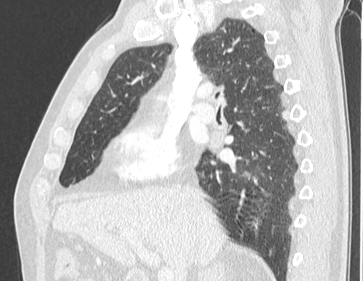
Thoracic CT with intravenous contrast, sagittal reformat, lung window (level -600, width 1600 HU).
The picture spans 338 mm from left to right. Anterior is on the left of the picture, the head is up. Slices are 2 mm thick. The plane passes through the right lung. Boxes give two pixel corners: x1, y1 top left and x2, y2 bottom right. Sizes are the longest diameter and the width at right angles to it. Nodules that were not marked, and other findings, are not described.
Findings: A solid nodule is seen in the right mid zone, posteriorly; it measures about 0.9 x 0.6 cm on this plane. Its bounding box is x1=282 y1=112 x2=289 y2=119.
IMPRESSION: Solid nodule in the right mid lung, 0.9 cm.